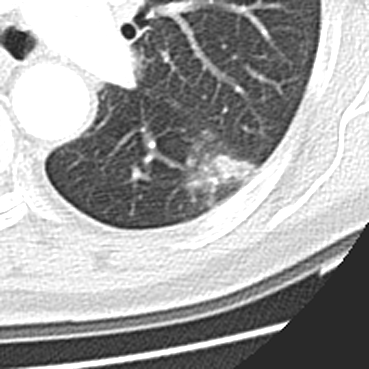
Chest CT, transverse slice, magnified, lung window settings.
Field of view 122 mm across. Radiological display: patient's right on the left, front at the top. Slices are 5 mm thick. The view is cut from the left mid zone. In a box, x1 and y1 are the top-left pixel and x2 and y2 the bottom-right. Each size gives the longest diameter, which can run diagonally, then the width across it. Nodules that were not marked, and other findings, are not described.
Description: A solid mass is seen in the left mid lung; it measures about 2.6 x 2.3 cm on this slice. Position: x1=185 y1=132 x2=257 y2=203.